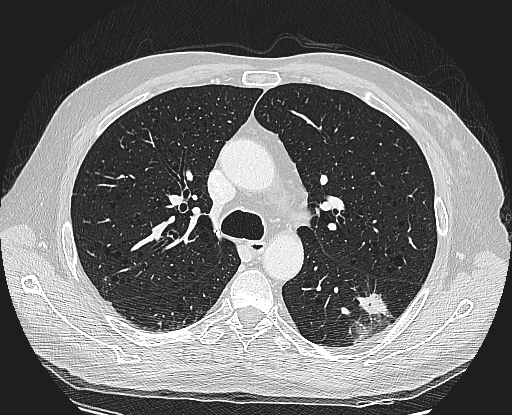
Chest CT, axial image, lung window.
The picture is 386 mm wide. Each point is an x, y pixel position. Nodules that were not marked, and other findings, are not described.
On this image: There is a mass in the left lung, posteriorly, measuring about 39 by 32 mm. It lies at (375, 316).
Summary: Mass in the left lung, 39 mm.